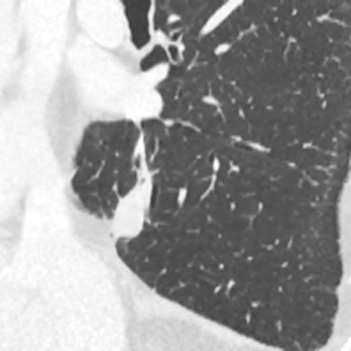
CT of the lungs, magnified sagittal reformatted image, lung window (level -600, width 1600 HU).
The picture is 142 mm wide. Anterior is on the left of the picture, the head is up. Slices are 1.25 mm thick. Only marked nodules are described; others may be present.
FINDINGS: There is a solid nodule in the lung, measuring about 30 by 14 mm. It is dense throughout, with no ground-glass part.